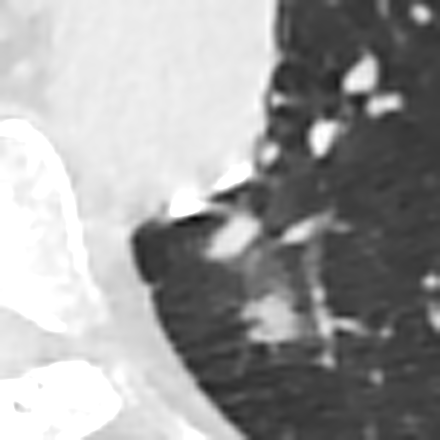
CT of the chest, axial slice, magnified, lung window settings.
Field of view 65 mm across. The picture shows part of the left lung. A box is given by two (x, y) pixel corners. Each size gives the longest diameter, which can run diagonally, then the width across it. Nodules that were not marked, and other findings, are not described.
{"findings": "This slice shows a solid pulmonary nodule of about 7 x 5 mm in the left lung.", "position": "(266, 296)-(294, 341)."}